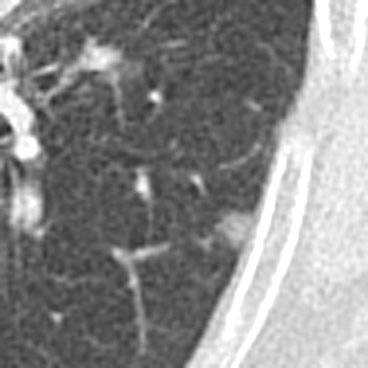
CT of the chest, axial slice, magnified, lung window (level -600, width 1600 HU).
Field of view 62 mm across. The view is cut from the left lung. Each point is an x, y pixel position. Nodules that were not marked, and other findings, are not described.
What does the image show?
A solid nodule is seen in the left lung; it measures about 7 mm on this slice.
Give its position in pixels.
Location on the image: (235, 226).